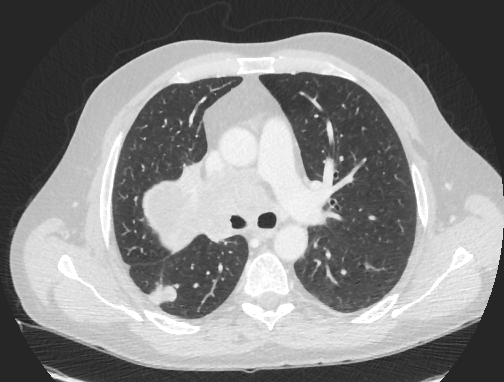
Chest CT, series of five axial images, cranial to caudal, lung window (level -500, width 1500 HU).
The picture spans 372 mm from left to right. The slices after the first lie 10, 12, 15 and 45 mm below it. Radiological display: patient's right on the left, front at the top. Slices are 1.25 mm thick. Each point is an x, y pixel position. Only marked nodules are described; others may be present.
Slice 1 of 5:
A solid nodule is seen in the right lung, posterior; it measures about 13 by 10 mm on this slice. It lies at (157, 297).
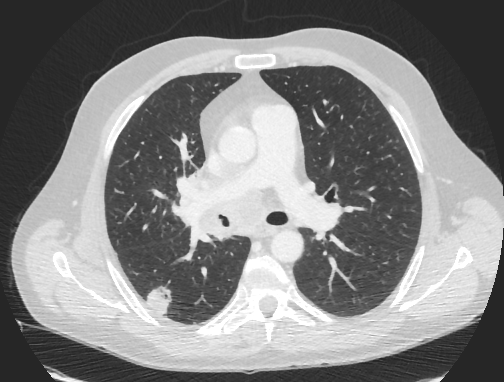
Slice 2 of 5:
It measures about 19 by 16 mm on this slice. Position: (155, 301).
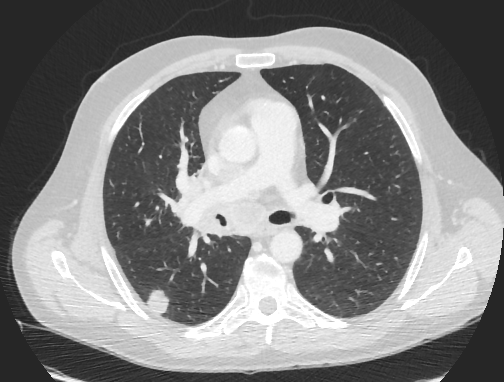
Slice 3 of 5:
The nodule measures about 16 by 15 mm here. Position: (155, 303).
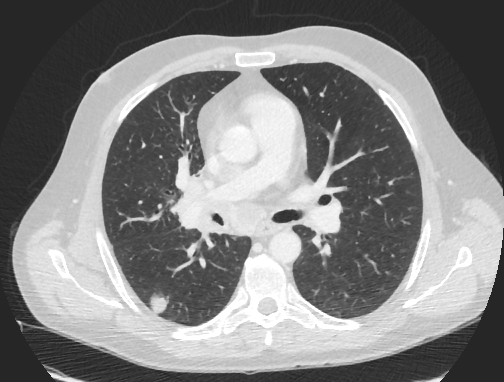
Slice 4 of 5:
At this level it is about 13 by 11 mm. It lies at (160, 305).
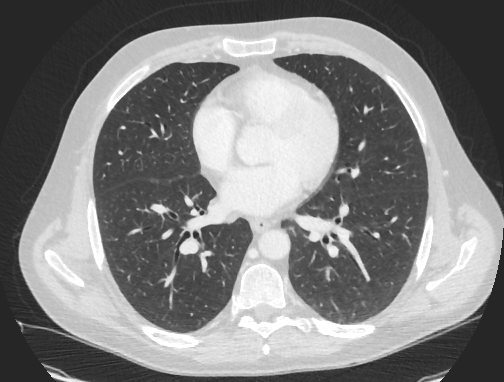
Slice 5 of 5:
No nodule is recorded at this level.
Summary: Solid nodule in the right lung, up to 19 mm on these images.